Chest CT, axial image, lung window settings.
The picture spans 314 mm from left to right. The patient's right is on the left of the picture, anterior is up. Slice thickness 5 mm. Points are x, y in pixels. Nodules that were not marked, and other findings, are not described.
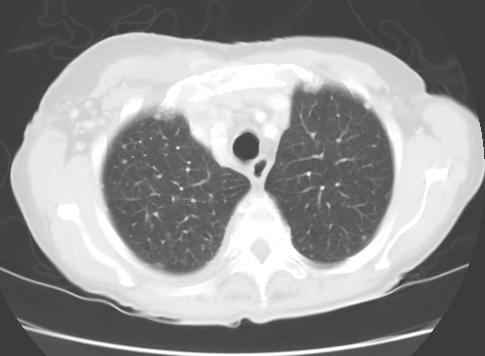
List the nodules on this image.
Four nodules are seen on this slice. (1) 4 mm nodule in the upper zone of the right lung, anteriorly, peripheral, at (124, 145). (2) 4 mm nodule in the right upper lung, anterior, at (124, 161). (3) Nodule, 5 mm, in the right upper zone, anterior, at (158, 117). (4) Nodule, 4 mm, in the left upper lung, posteriorly, peripheral, at (364, 238).